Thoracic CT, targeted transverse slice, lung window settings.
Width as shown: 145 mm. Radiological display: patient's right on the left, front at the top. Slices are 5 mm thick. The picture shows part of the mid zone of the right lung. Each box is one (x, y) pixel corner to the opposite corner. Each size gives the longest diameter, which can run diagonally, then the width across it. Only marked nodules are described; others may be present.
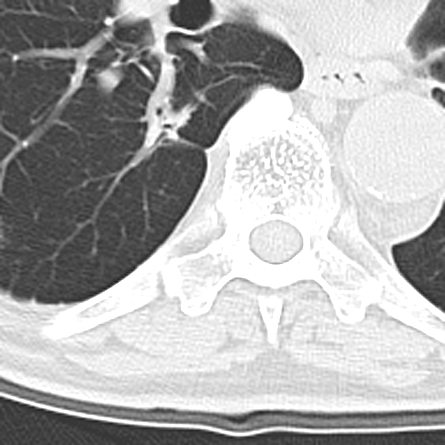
On this image: Pulmonary nodule in the mid zone of the right lung, about 15 x 13 mm. Location on the image: (161, 104) to (195, 142).